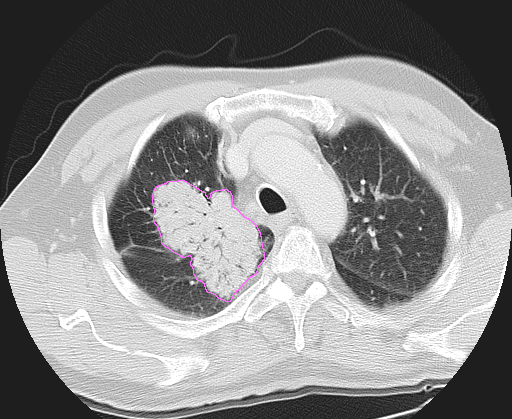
CT of the lungs with intravenous contrast, axial image, lung window (level -450, width 1500 HU).
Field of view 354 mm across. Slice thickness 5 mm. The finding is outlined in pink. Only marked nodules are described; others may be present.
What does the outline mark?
There is a solid mass in the right apical zone, against the mediastinum or hilum, measuring about 93 by 61 mm.